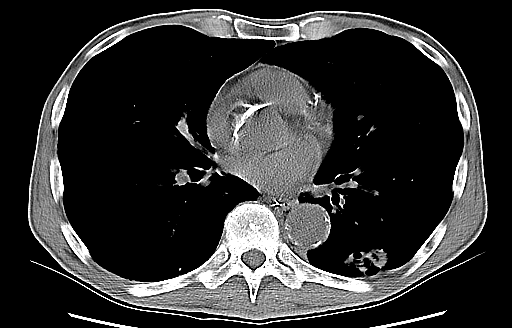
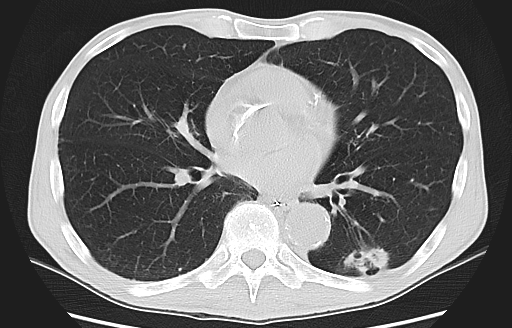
CT of the lungs, axial image, mediastinal window, then lung window.
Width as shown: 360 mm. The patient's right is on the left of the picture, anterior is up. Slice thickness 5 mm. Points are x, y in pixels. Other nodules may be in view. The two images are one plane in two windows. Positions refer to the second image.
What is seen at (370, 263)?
Mass in the left lung, posterior, in contact with the chest wall pleura, about 32 by 20 mm. A small air space lies inside it, an air bronchogram or a cavity.